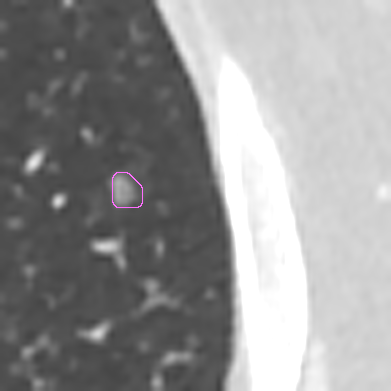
Thoracic CT, magnified axial image, lung window settings.
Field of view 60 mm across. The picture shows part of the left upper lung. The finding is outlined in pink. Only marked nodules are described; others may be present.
- Findings: Pulmonary nodule in the upper zone of the left lung, about 0.6 x 0.5 cm.
- Impression: Left upper lung: pulmonary nodule, mean diameter 0.5 cm.